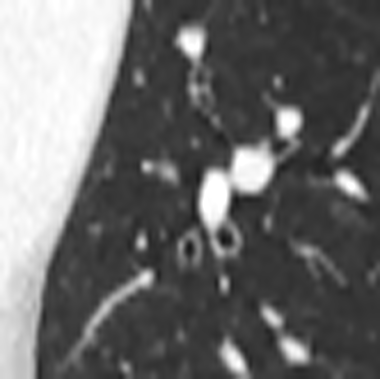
CT of the chest, targeted coronal reconstruction, lung window (level -450, width 1500 HU).
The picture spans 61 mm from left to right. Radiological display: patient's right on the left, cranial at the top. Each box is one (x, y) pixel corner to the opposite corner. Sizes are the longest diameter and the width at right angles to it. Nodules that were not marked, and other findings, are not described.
On this image: This plane shows a nodule of about 0.3 x 0.2 cm in the lung. Position: (164, 163) to (179, 177).